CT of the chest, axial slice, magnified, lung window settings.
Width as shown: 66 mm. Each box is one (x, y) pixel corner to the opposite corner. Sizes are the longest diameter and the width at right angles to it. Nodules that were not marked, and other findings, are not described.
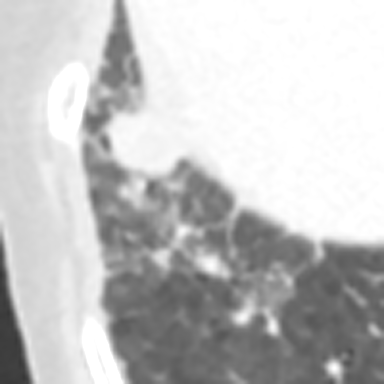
{"findings": "Solid nodule in the lung, about 14 by 12 mm.", "position": "(111, 105) to (187, 179)."}